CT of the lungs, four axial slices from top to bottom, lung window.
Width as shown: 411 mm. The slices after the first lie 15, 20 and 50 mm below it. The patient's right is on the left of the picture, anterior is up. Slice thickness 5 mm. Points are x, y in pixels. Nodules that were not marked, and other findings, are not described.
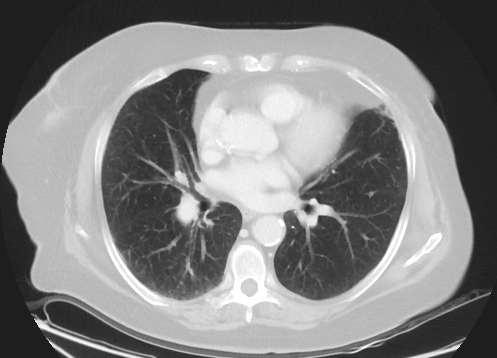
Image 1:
A solid mass is seen in the right lung; it measures about 26 by 22 mm on this slice. Location on the image: (188, 211).
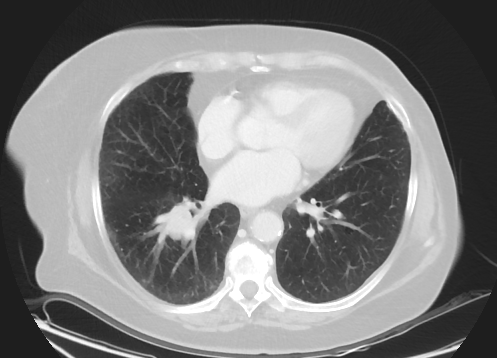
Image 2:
Solid mass in the right lung, about 32 by 30 mm. Location on the image: (179, 225).
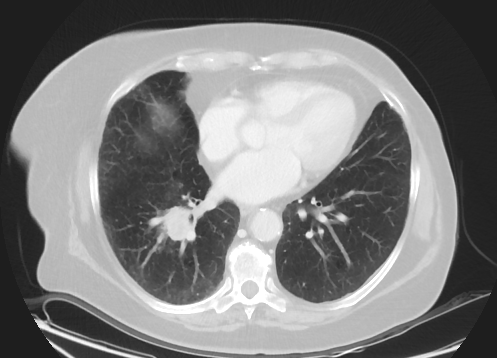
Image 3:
This slice shows a solid mass of about 30 by 28 mm in the right lung. It is of uniform soft-tissue density and hides the vessels within it. It lies at (175, 223).
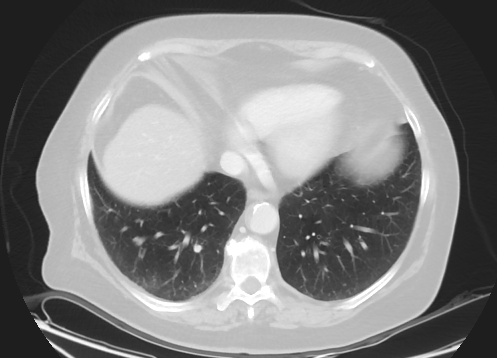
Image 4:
No nodule is recorded at this level.
Conclusion: Solid mass in the right lung, up to 32 mm on these images.